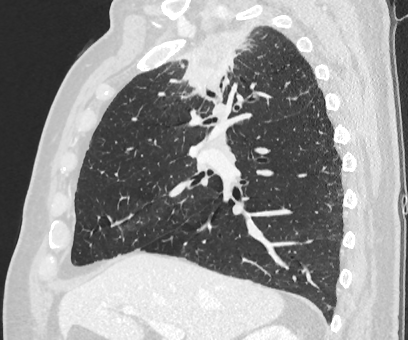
CT of the lungs with intravenous contrast, sagittal reformatted image, lung window settings.
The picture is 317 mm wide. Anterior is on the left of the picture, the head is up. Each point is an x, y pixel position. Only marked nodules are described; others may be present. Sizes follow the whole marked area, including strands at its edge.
On this image: A solid mass is seen in the upper lobe, anterior; it measures about 66 by 39 mm on this plane. It is dense throughout, with no ground-glass part. Location on the image: (207, 65).